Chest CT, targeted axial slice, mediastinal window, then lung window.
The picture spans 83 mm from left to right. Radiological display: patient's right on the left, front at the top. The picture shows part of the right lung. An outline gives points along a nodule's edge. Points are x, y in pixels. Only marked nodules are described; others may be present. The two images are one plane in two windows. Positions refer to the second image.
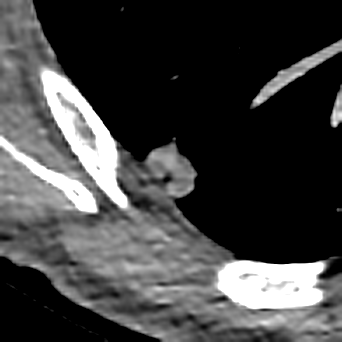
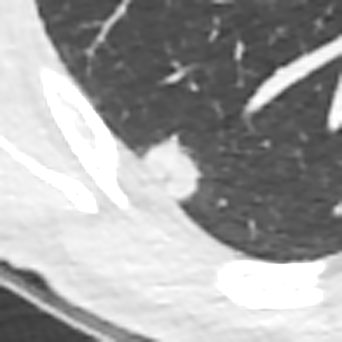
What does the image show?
A solid pulmonary nodule is seen in the right lung, abutting the pleura; it measures about 16 by 12 mm on this slice.
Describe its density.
It is dense throughout, with no ground-glass part.
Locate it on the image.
Its edge follows 151,147 143,159 150,179 173,198 194,197 201,169 197,161 181,155 180,141.